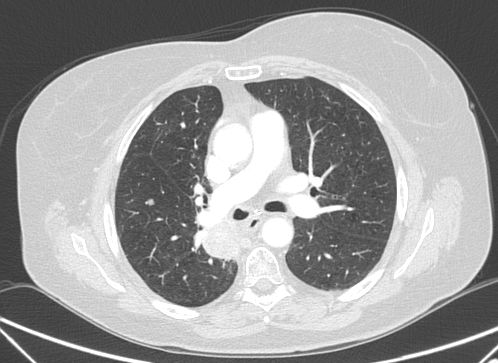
Thoracic CT, contrast-enhanced, series of six axial images, cranial to caudal, lung window.
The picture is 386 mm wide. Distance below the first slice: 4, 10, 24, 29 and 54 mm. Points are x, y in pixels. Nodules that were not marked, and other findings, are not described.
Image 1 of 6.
Two lesions are seen on this slice. (1) Pulmonary nodule, 4 mm, in the right mid zone, away from the chest wall, at (151, 202). (2) 31 by 26 mm solid mass in the mid zone of the right lung, posterior, abutting the mediastinal or hilar structures, at (220, 243).
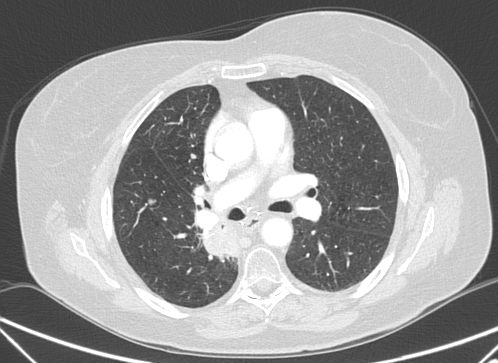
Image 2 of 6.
There are two pulmonary nodules on this slice. (1) 5 mm pulmonary nodule in the right mid lung, surrounded by aerated lung, at (150, 201). (2) 27 by 25 mm solid mass in the right mid lung, posterior, abutting the mediastinal or hilar structures, at (223, 241).
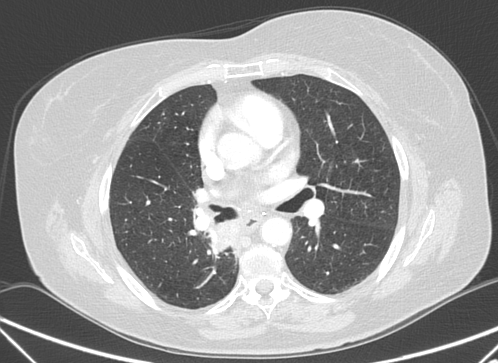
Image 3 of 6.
There is a solid mass in the right mid zone, posterior, measuring about 23 by 18 mm. It lies at (225, 236).
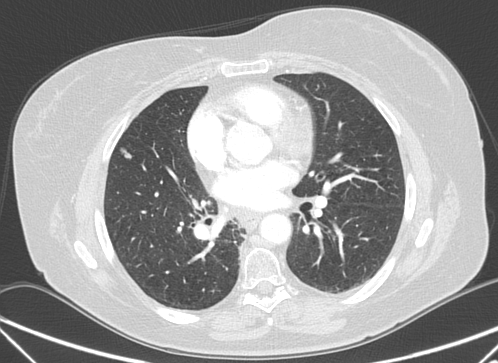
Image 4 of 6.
This slice shows a pulmonary nodule of about 6 by 4 mm in the right mid lung. Position: (128, 155).
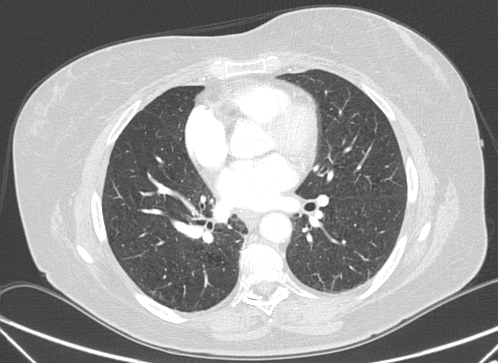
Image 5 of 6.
No nodule is marked on this slice.
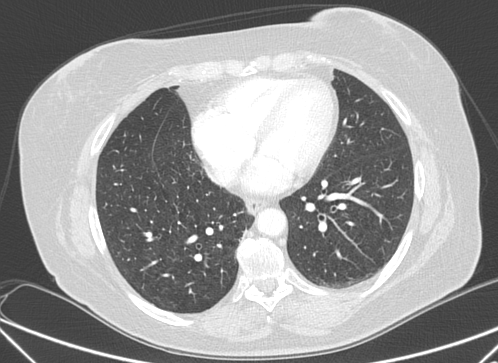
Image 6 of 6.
No marked nodule on this slice.
IMPRESSION: These slices show three lesions in the right lung.